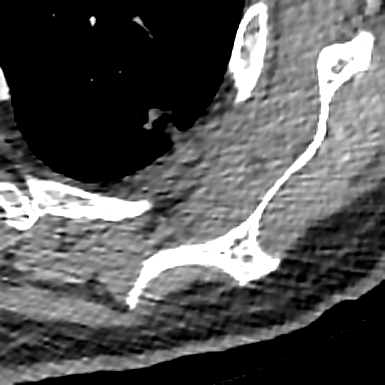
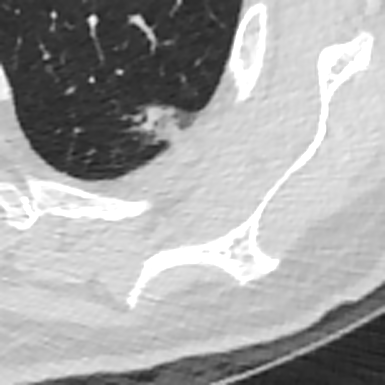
CT of the lungs, targeted transverse slice, shown in a soft-tissue window and a lung window.
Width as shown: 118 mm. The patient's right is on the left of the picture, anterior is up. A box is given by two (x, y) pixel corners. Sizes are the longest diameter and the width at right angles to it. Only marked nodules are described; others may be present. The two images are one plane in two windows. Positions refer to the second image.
Findings: A nodule is seen in the lung, against the costal pleura; it measures about 2.1 x 1.3 cm on this slice. Its bounding box is (131, 105)-(196, 146).
Summary: 2.1 cm nodule in the lung.